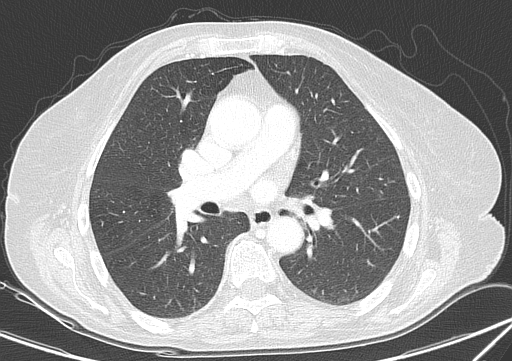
Thoracic CT, four axial slices from top to bottom, lung window settings.
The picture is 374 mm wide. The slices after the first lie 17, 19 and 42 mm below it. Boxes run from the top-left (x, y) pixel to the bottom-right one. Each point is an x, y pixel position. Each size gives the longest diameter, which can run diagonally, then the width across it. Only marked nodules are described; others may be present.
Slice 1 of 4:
No marked nodule on this slice.
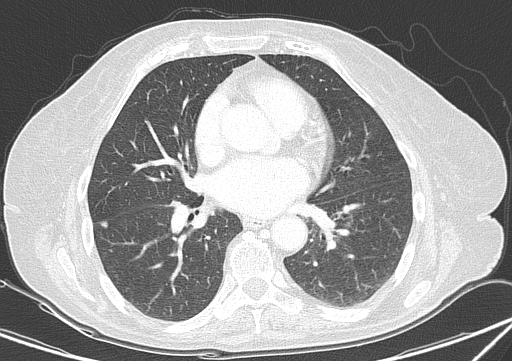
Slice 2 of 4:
Nodule in the mid zone of the right lung, peripheral, about 0.6 x 0.6 cm. It lies within (100, 221) to (108, 228).
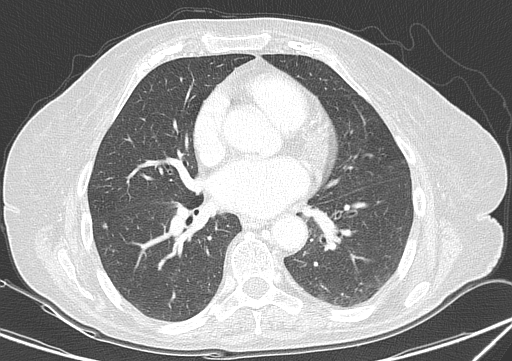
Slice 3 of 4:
At this level it is about 0.5 x 0.4 cm. Location on the image: (105, 226).
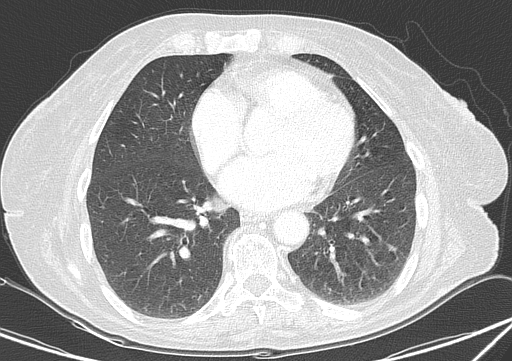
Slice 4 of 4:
No marked nodule on this slice.
IMPRESSION: Nodule in the right mid zone, up to 0.6 cm on these images.